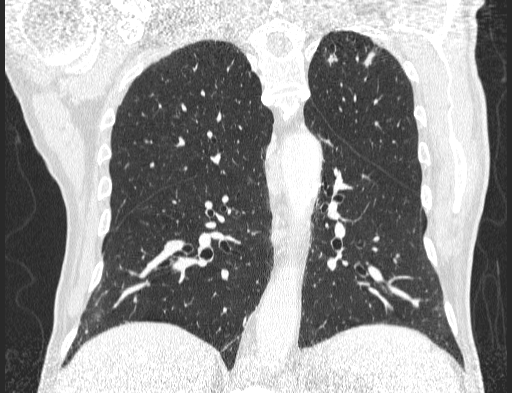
CT of the lungs, contrast-enhanced, coronal reformatted image, lung window settings.
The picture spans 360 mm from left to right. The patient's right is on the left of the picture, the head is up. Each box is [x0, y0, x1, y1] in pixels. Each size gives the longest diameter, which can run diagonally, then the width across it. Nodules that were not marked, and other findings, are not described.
This plane shows two pulmonary nodules. (1) 8 mm solid nodule in the left lung, within [327, 54, 338, 64]. (2) 12 by 6 mm solid nodule in the left lung, within [364, 53, 375, 67].